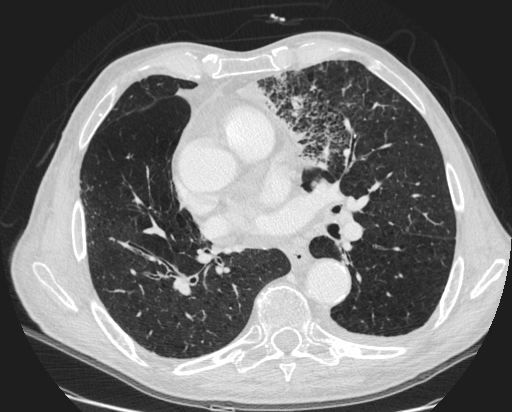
CT of the lungs, contrast-enhanced, an overview slice, then enlarged views.
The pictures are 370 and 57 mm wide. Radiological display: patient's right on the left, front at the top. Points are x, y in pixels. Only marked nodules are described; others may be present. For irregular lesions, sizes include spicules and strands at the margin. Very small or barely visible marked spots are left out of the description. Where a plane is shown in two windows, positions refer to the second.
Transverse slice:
There are two pulmonary lesions on this slice. (1) 77 x 30 mm solid mass, anterior, at (292, 149). (2) Solid nodule, 14 x 10 mm, in the left lung, anteriorly, at (295, 101).
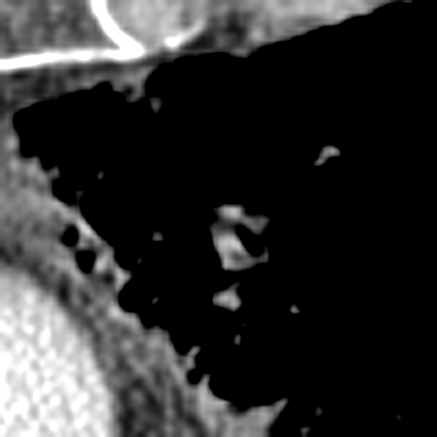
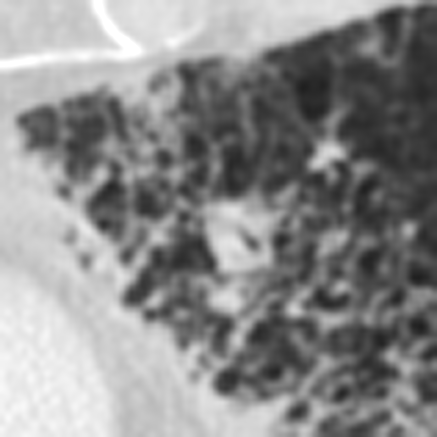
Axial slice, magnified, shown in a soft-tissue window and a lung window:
This slice shows a solid nodule of about 14 x 10 mm in the lung. It is dense throughout, with no ground-glass part.
Impression: These slices show multiple lesions.